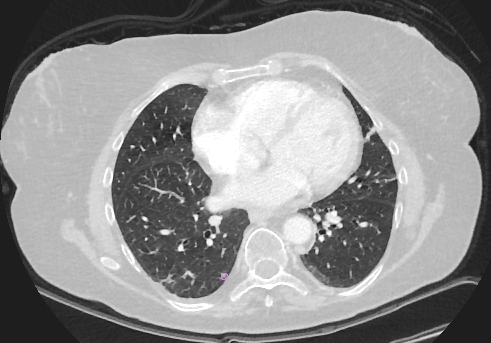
Chest CT, contrast-enhanced, axial image, lung window settings.
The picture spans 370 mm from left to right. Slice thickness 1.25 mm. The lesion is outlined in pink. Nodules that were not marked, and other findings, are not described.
A nodule is seen in the right lower zone, posterior; it measures about 4 mm on this slice.